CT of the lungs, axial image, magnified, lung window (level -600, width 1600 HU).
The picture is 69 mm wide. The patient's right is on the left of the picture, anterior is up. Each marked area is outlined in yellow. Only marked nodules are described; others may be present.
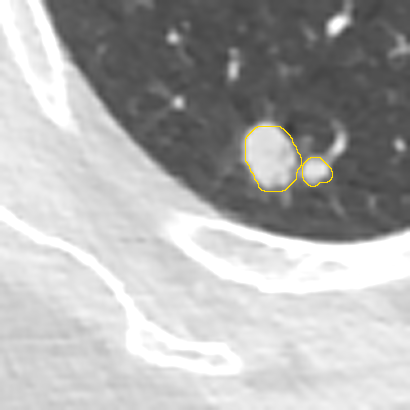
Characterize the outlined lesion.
A solid nodule is seen in the lung, peripheral; it measures about 11 x 8 mm in its largest part on this slice. It is cut in two separate parts on this slice.
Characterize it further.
It is dense throughout, with no ground-glass part.